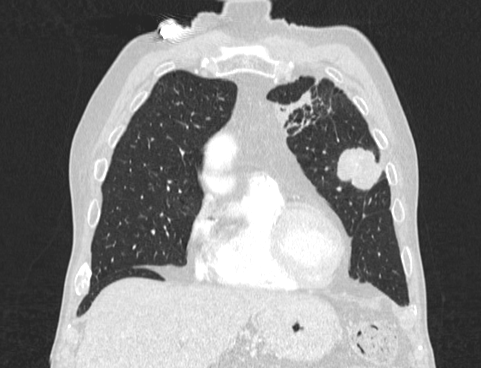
CT of the lungs, coronal reconstruction, lung window.
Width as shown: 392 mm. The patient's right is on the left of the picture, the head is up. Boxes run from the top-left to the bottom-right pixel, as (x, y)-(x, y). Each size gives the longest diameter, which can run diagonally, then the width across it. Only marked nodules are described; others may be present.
A solid mass is seen in the left lung; it measures about 37 by 33 mm on this plane. It is dense throughout, with no ground-glass part. Location on the image: (338, 148)-(381, 188).